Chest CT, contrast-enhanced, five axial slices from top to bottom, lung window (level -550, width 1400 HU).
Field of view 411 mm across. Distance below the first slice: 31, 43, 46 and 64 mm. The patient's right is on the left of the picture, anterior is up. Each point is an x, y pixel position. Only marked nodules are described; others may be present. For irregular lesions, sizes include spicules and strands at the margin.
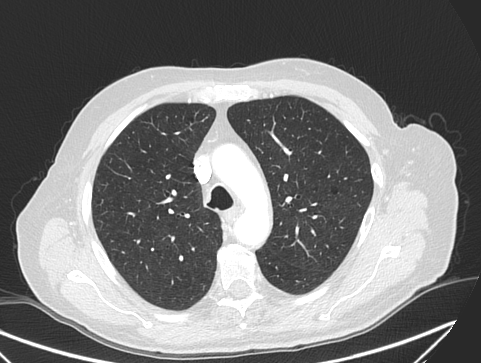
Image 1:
No marked nodule on this slice.
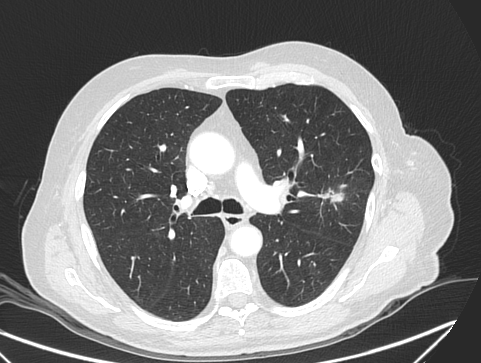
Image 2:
A solid nodule is seen in the mid zone of the left lung; it measures about 19 x 10 mm on this slice. It lies at (339, 197).
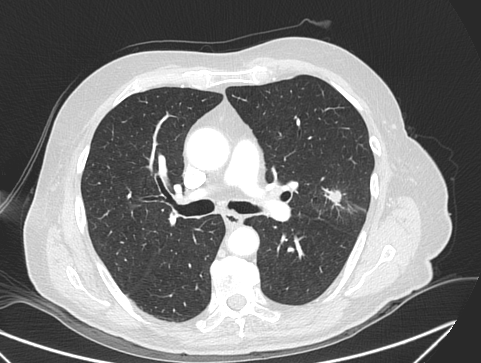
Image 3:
About 12 x 11 mm here. Location on the image: (336, 197).
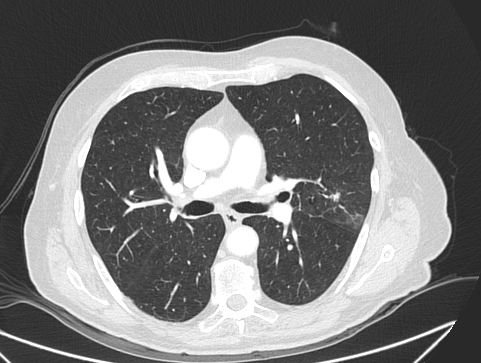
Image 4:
It measures about 8 x 6 mm on this slice. Position: (337, 197).
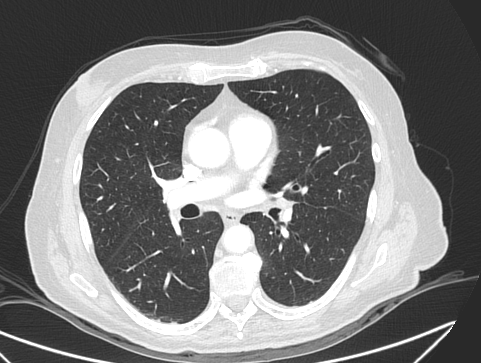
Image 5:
No nodule is marked on this slice.
IMPRESSION: Nodule in the left mid lung, up to 19 mm on these images.